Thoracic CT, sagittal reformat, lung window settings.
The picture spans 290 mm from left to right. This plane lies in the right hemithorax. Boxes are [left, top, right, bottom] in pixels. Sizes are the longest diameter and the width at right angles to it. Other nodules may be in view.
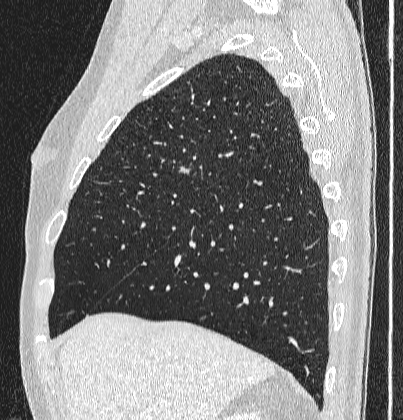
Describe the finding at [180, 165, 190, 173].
Part-solid lung nodule in the right lung, about 0.8 x 0.6 cm.